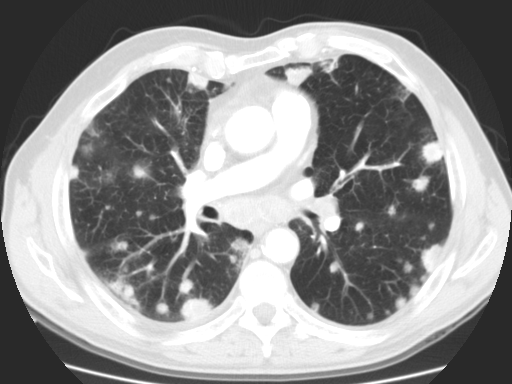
CT of the lungs with intravenous contrast, transverse slice, lung window.
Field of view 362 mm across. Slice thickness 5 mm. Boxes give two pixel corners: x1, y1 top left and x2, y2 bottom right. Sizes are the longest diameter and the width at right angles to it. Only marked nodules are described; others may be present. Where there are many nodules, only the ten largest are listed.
Findings: This slice shows many nodules. (1) 24 by 12 mm solid pulmonary nodule in the right lung, posterior, within x1=109 y1=280 x2=137 y2=304. (2) Pulmonary nodule, 11 by 9 mm, in the right mid lung, within x1=132 y1=166 x2=145 y2=178. (3) Pulmonary nodule, 12 by 10 mm, in the right mid lung, posterior, surrounded by aerated lung, within x1=179 y1=280 x2=194 y2=293. (4) 23 by 14 mm pulmonary nodule in the mid zone of the right lung, posterior, within x1=180 y1=298 x2=211 y2=317. (5) Pulmonary nodule, 16 by 10 mm, in the right mid lung, anteriorly, within x1=189 y1=73 x2=207 y2=89. (6) Pulmonary nodule, 12 by 11 mm, in the mid zone of the right lung, posterior, within x1=232 y1=239 x2=249 y2=253. (7) Pulmonary nodule, 20 by 14 mm, in the left mid zone, anteriorly, abutting the mediastinal or hilar structures, within x1=285 y1=68 x2=312 y2=86. (8) 14 by 10 mm pulmonary nodule in the left mid zone, within x1=413 y1=175 x2=429 y2=192. (9) Pulmonary nodule, 22 by 12 mm, in the mid zone of the left lung, posterior, in contact with the chest wall pleura, within x1=422 y1=244 x2=440 y2=273. (10) Pulmonary nodule, 19 by 16 mm, in the left mid zone, abutting the pleura, within x1=422 y1=142 x2=441 y2=167.
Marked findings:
Multiple pulmonary nodules in both lungs, up to 24 mm here.